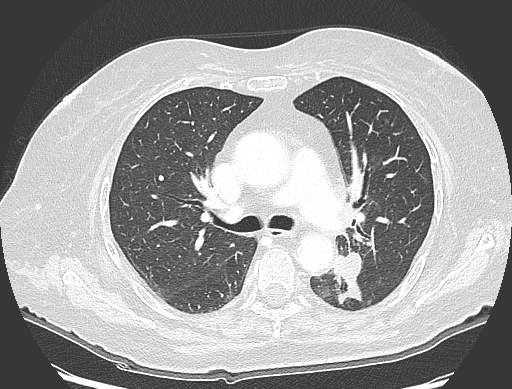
Chest CT, axial image, lung window settings.
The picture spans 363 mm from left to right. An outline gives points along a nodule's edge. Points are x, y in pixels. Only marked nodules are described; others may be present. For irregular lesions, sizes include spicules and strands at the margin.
On this image: Irregularly shaped solid mass in the mid zone of the left lung, posteriorly, against the mediastinum or hilum, about 3.8 x 2.7 cm. It is dense throughout, with no ground-glass part. Its edge follows 358,253 347,257 341,256 332,263 339,285 343,275 348,284 348,289 343,294 337,295 340,303 347,296 360,298 357,278 362,269 362,260.